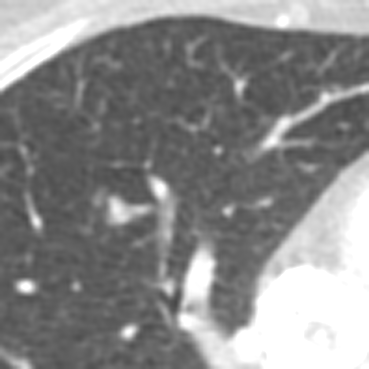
CT of the lungs, enlarged axial image, lung window (level -600, width 1600 HU).
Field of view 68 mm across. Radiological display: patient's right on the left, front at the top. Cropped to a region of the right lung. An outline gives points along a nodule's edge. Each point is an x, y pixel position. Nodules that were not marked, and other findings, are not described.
Description: This slice shows a solid nodule of about 8 by 6 mm in the right lung. This slice passes near its upper edge. Outline: 110,194 105,222 114,230 128,230 133,225 133,207 122,195.